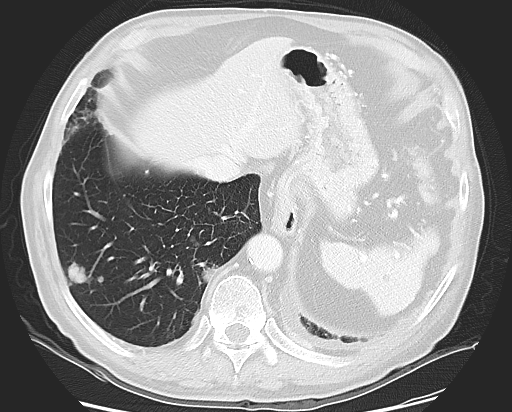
CT of the lungs, contrast-enhanced, transverse slice, lung window (level -500, width 1500 HU).
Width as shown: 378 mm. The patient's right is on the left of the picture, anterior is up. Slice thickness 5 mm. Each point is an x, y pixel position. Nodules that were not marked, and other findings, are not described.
On this image: Three nodules are seen on this slice. (1) 17 by 12 mm nodule in the right lower lung, posteriorly, close to the pleura, at (79, 271). (2) Nodule, 6 by 4 mm, in the right lower lung, at (147, 173). (3) Nodule, 19 by 11 mm, in the right lower zone, posterior, at (206, 274).
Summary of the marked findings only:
Multiple pulmonary nodules in the right lung, up to 19 mm here.